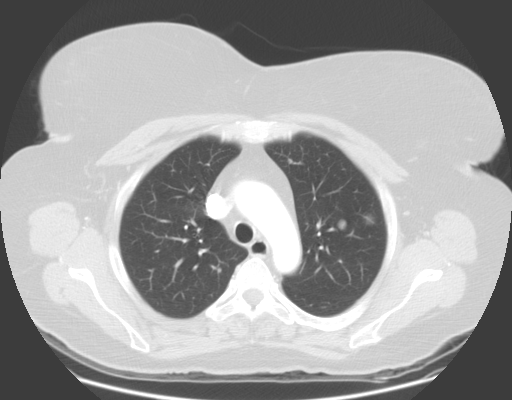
Chest CT, series of six axial images, cranial to caudal, lung window (level -600, width 1600 HU).
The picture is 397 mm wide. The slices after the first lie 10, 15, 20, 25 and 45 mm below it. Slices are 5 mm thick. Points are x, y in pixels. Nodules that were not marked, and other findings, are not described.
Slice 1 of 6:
This slice shows two pulmonary nodules. (1) 8 x 6 mm nodule in the left upper zone, away from the chest wall, at (342, 225). (2) Solid nodule, 7 mm, in the left upper lung, at (370, 220).
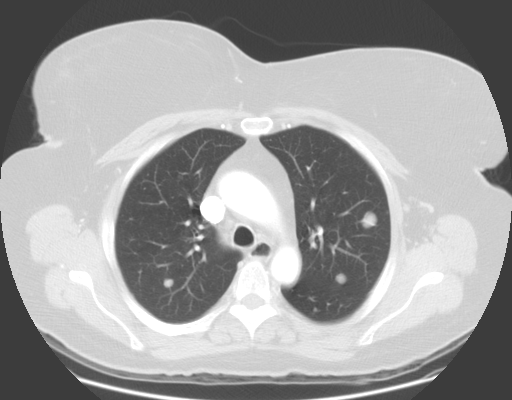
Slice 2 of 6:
This slice shows three pulmonary nodules. (1) 8 mm nodule in the upper zone of the right lung, posterior, surrounded by aerated lung, at (169, 282). (2) 10 x 9 mm nodule in the upper zone of the left lung, posterior, surrounded by aerated lung, at (342, 279). (3) Solid nodule, 15 x 12 mm, in the upper zone of the left lung, subpleural, at (369, 219).
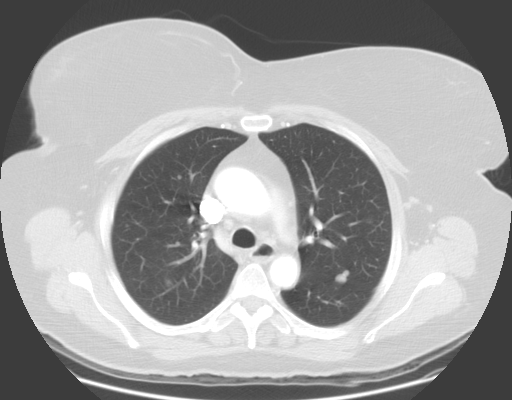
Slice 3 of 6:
Nodule in the upper zone of the left lung, posteriorly, surrounded by aerated lung, about 13 x 9 mm. Position: (341, 278).
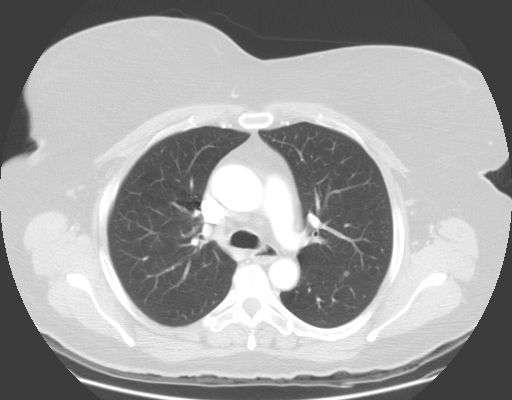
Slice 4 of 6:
A nodule is seen in the upper zone of the left lung, posteriorly; it measures about 5 mm on this slice. Location on the image: (346, 273).
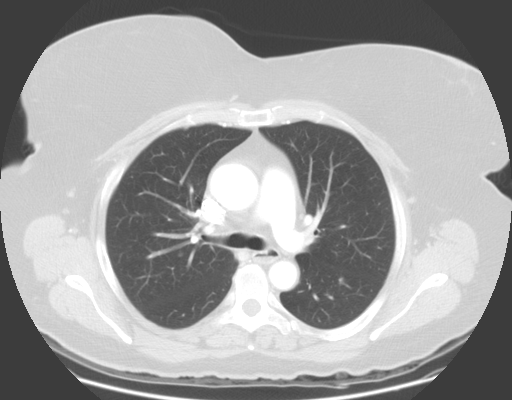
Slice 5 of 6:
There is a nodule in the left lung, posterior, surrounded by aerated lung, measuring about 5 mm. Location on the image: (341, 280).
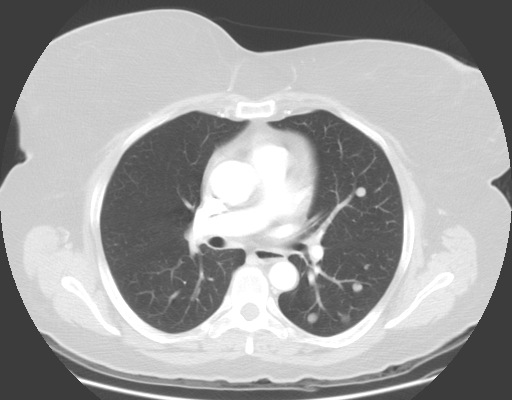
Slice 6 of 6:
This slice shows five pulmonary nodules. (1) Nodule, 9 mm, in the left mid zone, posteriorly, subpleural, at (312, 317). (2) 7 mm solid nodule in the left mid lung, posteriorly, at (344, 318). (3) Nodule, 9 x 7 mm, in the mid zone of the left lung, posterior, surrounded by aerated lung, at (357, 288). (4) Nodule, 10 x 8 mm, in the left mid lung, surrounded by aerated lung, at (361, 192). (5) Nodule, 5 mm, in the left mid zone, surrounded by aerated lung, at (366, 266).
Summary: Multiple pulmonary nodules in both lungs.